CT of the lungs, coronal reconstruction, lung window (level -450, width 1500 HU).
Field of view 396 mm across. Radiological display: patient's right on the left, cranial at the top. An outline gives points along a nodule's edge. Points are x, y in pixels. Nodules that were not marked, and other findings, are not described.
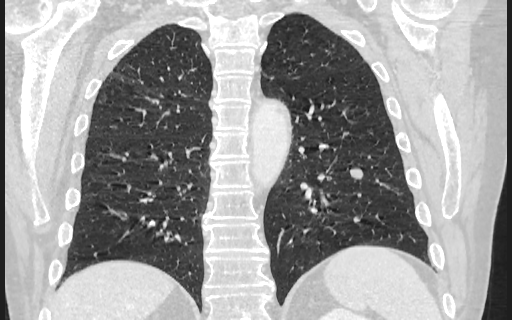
Description: This plane shows a solid lung nodule of about 12 x 11 mm in the left lung. Its outline runs through 351,168 350,170 351,177 354,180 361,180 364,176 361,168.
IMPRESSION: 12 mm solid lung nodule in the left lung.